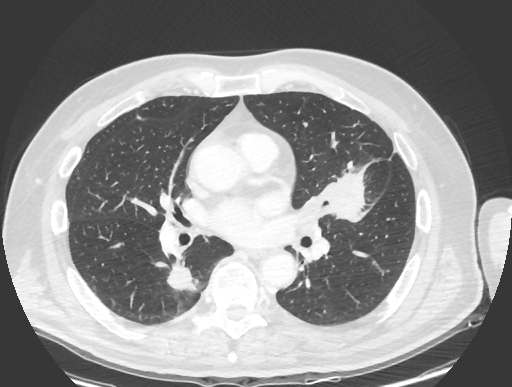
CT of the lungs with intravenous contrast, transverse slice, lung window.
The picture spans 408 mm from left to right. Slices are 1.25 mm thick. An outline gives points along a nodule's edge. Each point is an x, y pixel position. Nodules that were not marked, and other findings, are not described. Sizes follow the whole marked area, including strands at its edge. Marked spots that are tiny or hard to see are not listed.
Findings: This slice shows a group of merging nodules or irregular mass of about 61 x 40 mm in the left lung. Outline: (375, 160) (357, 172) (342, 174) (320, 195) (321, 204) (329, 204) (323, 215) (329, 214) (336, 221) (357, 223) (370, 213) (372, 207) (362, 210) (365, 205) (363, 176).